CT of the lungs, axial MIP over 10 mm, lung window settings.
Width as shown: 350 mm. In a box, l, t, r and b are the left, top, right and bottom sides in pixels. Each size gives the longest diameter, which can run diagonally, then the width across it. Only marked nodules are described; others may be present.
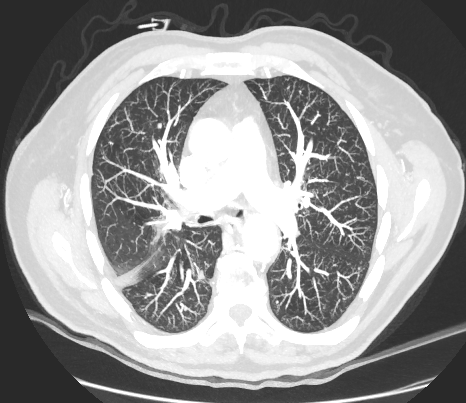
A solid nodule is seen in the right lung, posteriorly; it measures about 0.9 x 0.6 cm on this projection. Its bounding box is l=198, t=270, r=205, b=281.